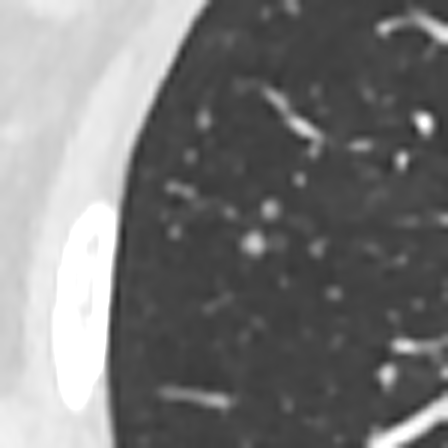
Thoracic CT, enlarged axial slice, lung window.
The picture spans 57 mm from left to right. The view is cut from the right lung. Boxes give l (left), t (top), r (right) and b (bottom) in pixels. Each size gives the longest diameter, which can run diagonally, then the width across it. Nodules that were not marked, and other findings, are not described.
Description: There is a cluster of touching nodules or irregular nodule in the right lung, surrounded by aerated lung, measuring about 8 x 4 mm. Location on the image: l=245, t=203, r=289, b=262.